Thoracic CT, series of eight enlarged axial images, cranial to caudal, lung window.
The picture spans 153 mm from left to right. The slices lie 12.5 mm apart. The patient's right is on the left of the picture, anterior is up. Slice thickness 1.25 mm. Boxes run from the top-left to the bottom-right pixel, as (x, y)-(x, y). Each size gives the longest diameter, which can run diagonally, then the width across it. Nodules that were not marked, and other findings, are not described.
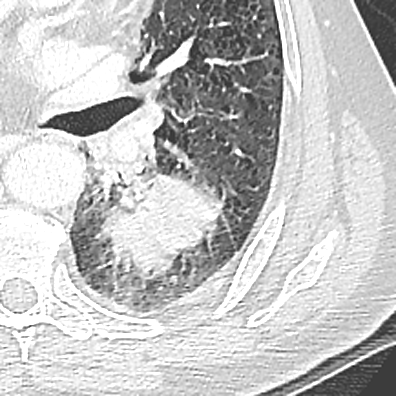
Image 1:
A solid mass is seen in the lung; it measures about 46 by 36 mm on this slice. Position: (108, 177)-(222, 271).
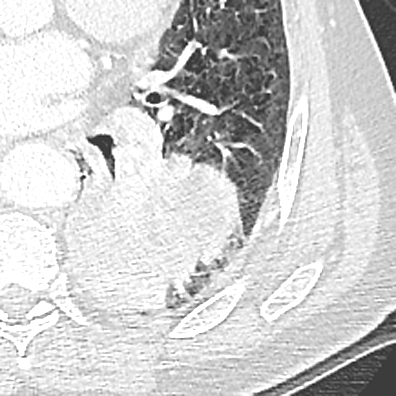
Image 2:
It measures about 76 by 61 mm on this slice. It lies within (68, 157)-(244, 311).
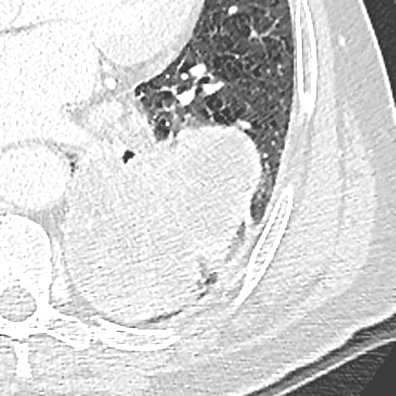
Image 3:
At this level it is about 89 by 70 mm. It lies within (64, 130)-(262, 318).
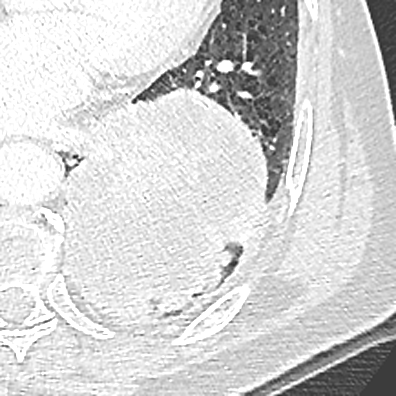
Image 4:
About 95 by 77 mm here. It is of uniform soft-tissue density and hides the vessels within it. Its bounding box is (66, 89)-(267, 324).
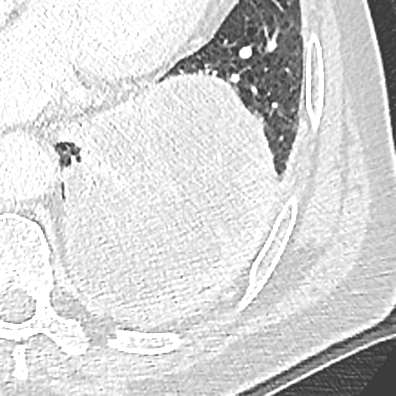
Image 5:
It measures about 99 by 83 mm on this slice. Its bounding box is (62, 78)-(275, 313).
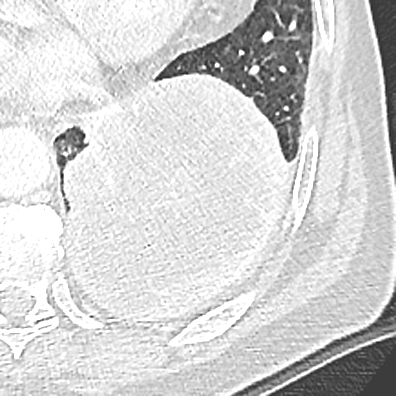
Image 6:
At this level it is about 100 by 84 mm. It lies within (64, 77)-(287, 317).
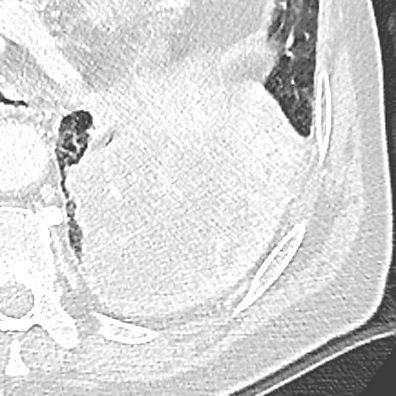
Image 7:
It measures about 105 by 79 mm on this slice. Its bounding box is (66, 84)-(302, 313).
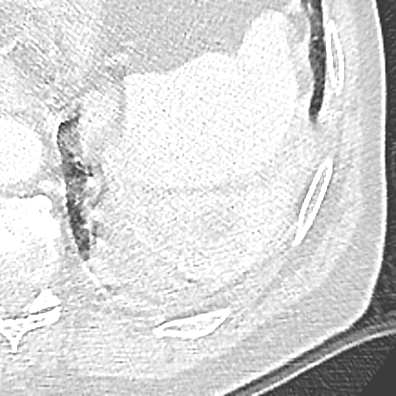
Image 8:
At this level it is about 81 by 50 mm. Location on the image: (91, 188)-(289, 286).
Summary: Solid mass in the lung, up to 105 mm on these images.